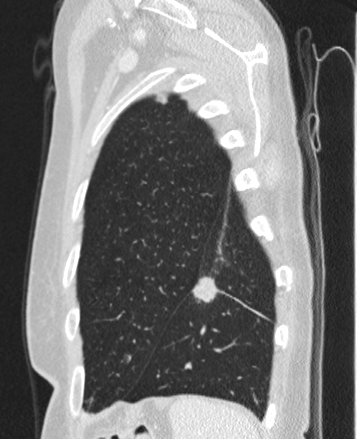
Thoracic CT, sagittal reformatted image, lung window (level -450, width 1500 HU).
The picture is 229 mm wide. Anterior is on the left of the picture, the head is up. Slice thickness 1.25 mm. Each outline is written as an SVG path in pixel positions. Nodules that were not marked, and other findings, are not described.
On this image: Solid nodule in the lower lobe, about 1.4 x 1.3 cm. It is dense throughout, with no ground-glass part. Outline: M203 279L202 282L197 285L195 293L201 298L208 299L214 295L216 289L211 279Z.
Conclusion: Solid nodule in the lower lobe, 1.4 cm.